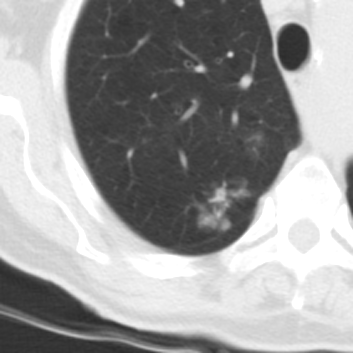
CT of the chest, series of six magnified axial images, cranial to caudal, lung window (level -550, width 1400 HU).
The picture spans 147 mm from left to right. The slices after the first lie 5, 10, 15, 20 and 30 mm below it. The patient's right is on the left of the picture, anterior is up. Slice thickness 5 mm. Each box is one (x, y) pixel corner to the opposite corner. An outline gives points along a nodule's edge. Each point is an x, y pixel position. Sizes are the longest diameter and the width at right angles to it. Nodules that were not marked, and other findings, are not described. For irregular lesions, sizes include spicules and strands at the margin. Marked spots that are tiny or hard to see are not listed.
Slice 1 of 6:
Irregular nodule or cluster of touching nodules in the lung, about 28 by 16 mm. It lies within (197, 179) to (251, 232).
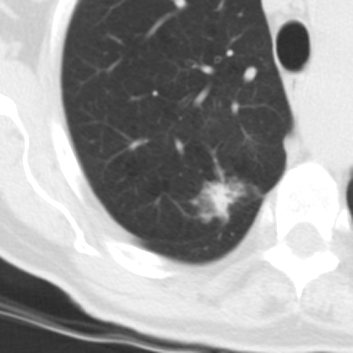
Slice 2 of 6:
There is a nodule in the lung, measuring about 24 by 20 mm. Outline: 243,179 238,176 229,176 224,181 206,181 192,201 198,215 203,220 218,220 228,225 232,218 232,207 248,196 248,189.
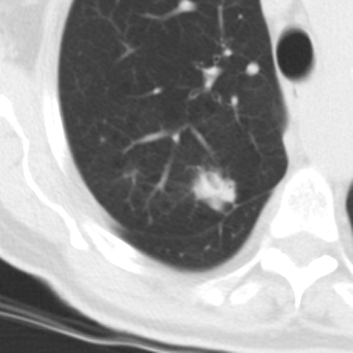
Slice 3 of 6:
There is a nodule in the lung, measuring about 21 by 18 mm. Outline: 200,168 191,179 191,193 195,199 216,211 223,211 228,203 236,202 237,186 234,179 226,177 219,167 207,171.
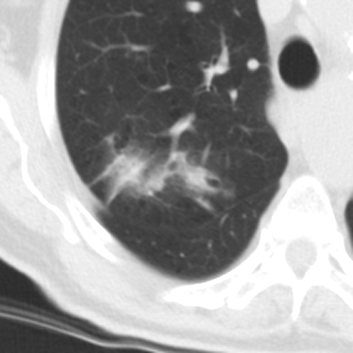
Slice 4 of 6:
An irregular mass or group of merging nodules is seen in the lung; it measures about 53 by 31 mm on this slice. Its edge follows 105,139 117,153 99,178 108,200 157,195 170,178 198,195 220,192 182,152 172,155 174,177 165,167 150,176 150,153 114,149 114,134.
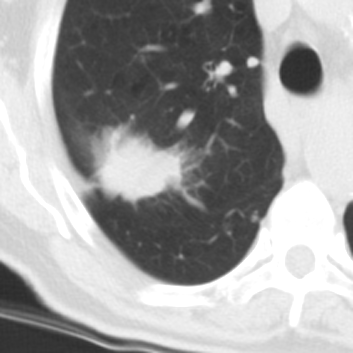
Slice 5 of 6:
A mass is seen in the lung, peripheral; it measures about 42 by 33 mm on this slice. Its outline runs through 94,137 94,160 89,181 100,196 140,205 167,191 178,191 183,186 180,153 159,147 147,132 133,129 129,122 104,127.
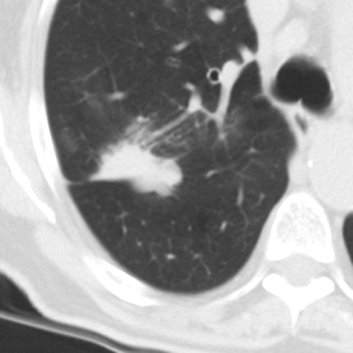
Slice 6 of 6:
This slice shows an irregular mass or group of merging nodules of about 39 by 34 mm in the lung. Outline: 138,117 117,143 102,149 90,180 94,183 125,181 141,193 173,196 183,179 181,167 151,149 153,138 150,120.
Impression: Mass in the lung, up to 53 mm on these images.